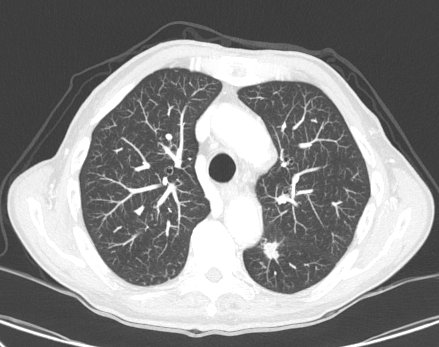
CT of the chest, contrast-enhanced, axial maximum intensity projection, 8 mm slab, lung window settings.
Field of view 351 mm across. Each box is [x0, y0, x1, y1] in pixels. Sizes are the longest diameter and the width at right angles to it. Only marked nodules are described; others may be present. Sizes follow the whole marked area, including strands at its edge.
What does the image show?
Cluster of touching nodules or irregular nodule in the left upper zone, posteriorly, about 20 by 16 mm.
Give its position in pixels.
Position: [260, 240, 280, 262].